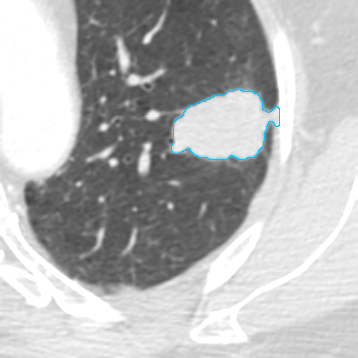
Thoracic CT, magnified transverse slice, lung window (level -600, width 1600 HU).
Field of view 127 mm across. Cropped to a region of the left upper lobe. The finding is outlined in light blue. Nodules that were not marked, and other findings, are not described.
Findings: This slice shows a solid lung mass of about 4.0 x 2.4 cm in the left upper lobe. It is of uniform soft-tissue density and hides the vessels within it.
IMPRESSION: 4.0 cm solid lung mass in the left upper lobe.